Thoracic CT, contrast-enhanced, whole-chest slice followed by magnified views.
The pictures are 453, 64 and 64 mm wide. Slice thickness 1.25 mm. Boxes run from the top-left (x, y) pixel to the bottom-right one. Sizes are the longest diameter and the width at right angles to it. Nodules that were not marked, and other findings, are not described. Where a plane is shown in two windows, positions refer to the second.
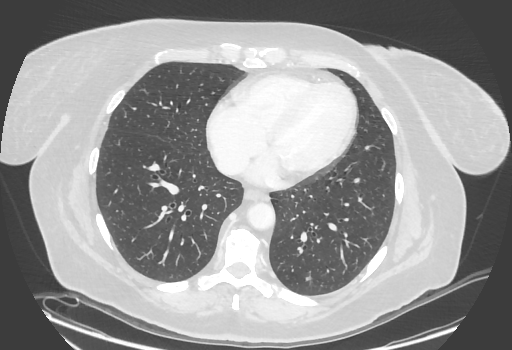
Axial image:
There is a nodule in the left lower zone, posteriorly, measuring about 0.6 x 0.4 cm. Location on the image: (306, 277) to (312, 281).
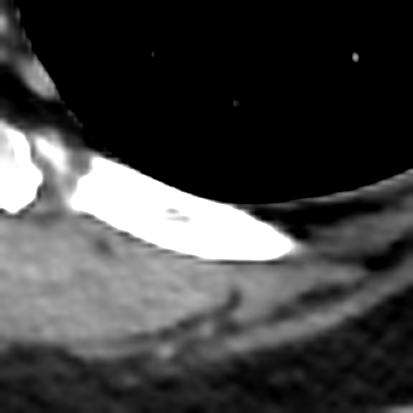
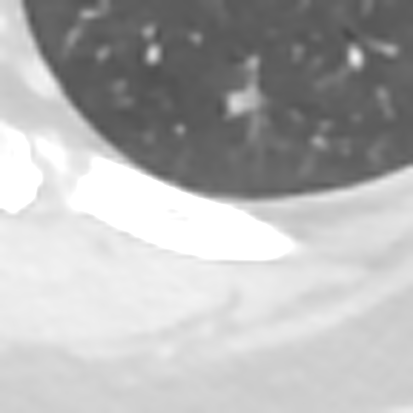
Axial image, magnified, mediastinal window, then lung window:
This slice shows a nodule of about 0.6 x 0.4 cm in the left lower zone. It lies within (229, 92) to (267, 119).
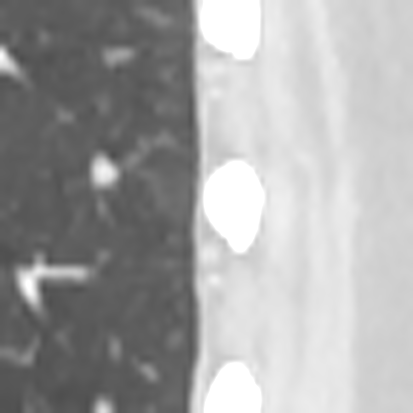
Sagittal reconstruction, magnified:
There is a nodule in the left lower zone, measuring about 0.5 x 0.5 cm. Position: (92, 162) to (122, 185).
Impression: Nodule in the left lower zone. It measures 0.6 x 0.4 cm on its widest slice and 4 mm from top to bottom, volume about 73 mm³.